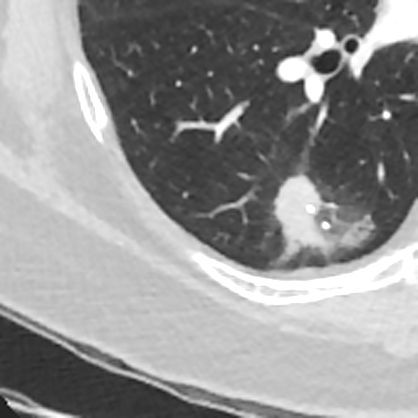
CT of the lungs, axial slice, magnified, lung window.
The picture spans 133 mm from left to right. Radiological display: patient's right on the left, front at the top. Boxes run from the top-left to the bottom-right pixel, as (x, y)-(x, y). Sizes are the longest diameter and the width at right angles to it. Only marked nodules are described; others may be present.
This slice shows a solid nodule of about 25 by 15 mm in the lung, close to the pleura. It is dense throughout, with no ground-glass part. Its bounding box is (277, 176)-(328, 249).